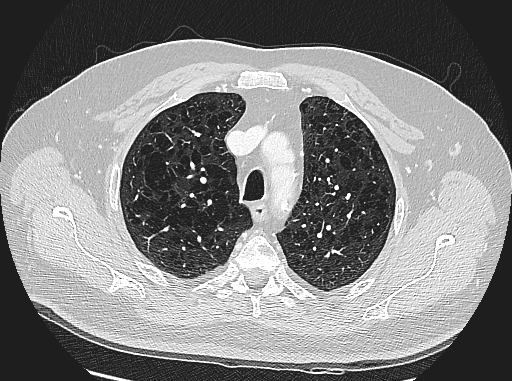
CT of the chest with intravenous contrast, six axial slices from top to bottom, lung window (level -450, width 1500 HU).
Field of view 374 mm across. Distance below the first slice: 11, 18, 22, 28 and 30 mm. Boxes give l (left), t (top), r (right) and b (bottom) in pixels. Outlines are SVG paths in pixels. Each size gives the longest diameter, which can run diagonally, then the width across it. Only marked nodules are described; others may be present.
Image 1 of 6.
No nodule is marked on this slice.
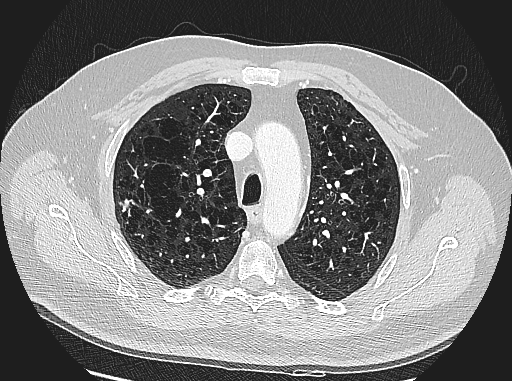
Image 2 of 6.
Solid nodule in the upper zone of the right lung, about 7 x 4 mm. This slice passes near its upper edge. Location on the image: l=120, t=202, r=128, b=208.
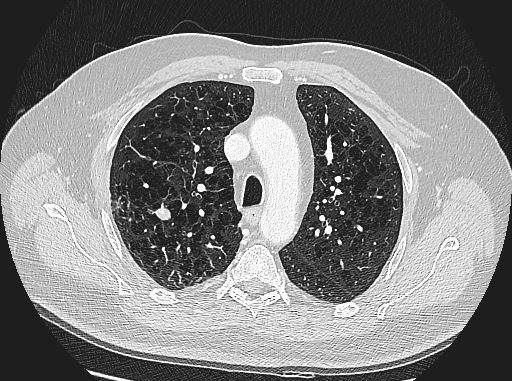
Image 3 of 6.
There is a solid nodule in the right upper zone, measuring about 12 x 10 mm. Its outline runs through M156 211V215L161 220L170 218V212L168 209L163 208Z.
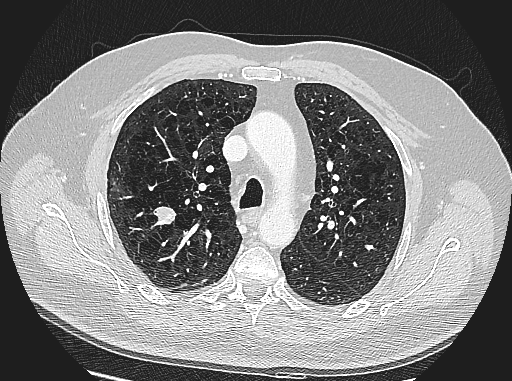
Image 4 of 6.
A solid nodule is seen in the upper zone of the right lung, away from the chest wall; it measures about 17 x 14 mm on this slice. Its edge follows M154 210L153 213L158 217L156 225L170 224L174 220L176 215L172 209L167 207H159Z.
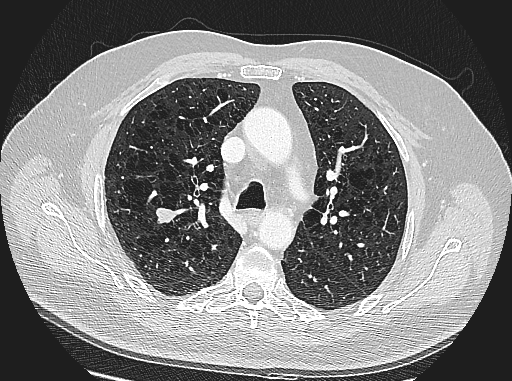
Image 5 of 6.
This slice shows a solid nodule of about 16 x 13 mm in the upper zone of the right lung, away from the chest wall. Outline: M158 209L156 211V214L158 217L157 222L160 225L169 223L176 215V213L171 210L162 208Z.
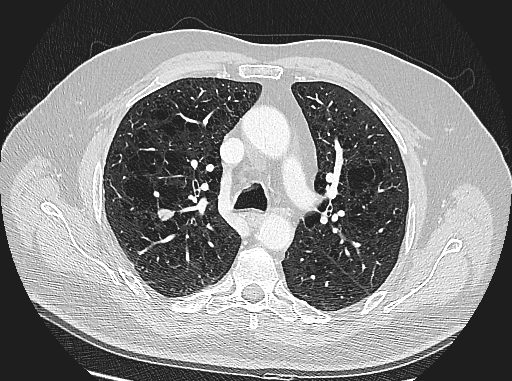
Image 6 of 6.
Solid nodule in the right upper zone, about 13 x 10 mm. Its edge follows M158 211V216L162 221H167L174 216L175 211L170 209H160Z.
Conclusion: Two nodules are seen on these slices in the right lung.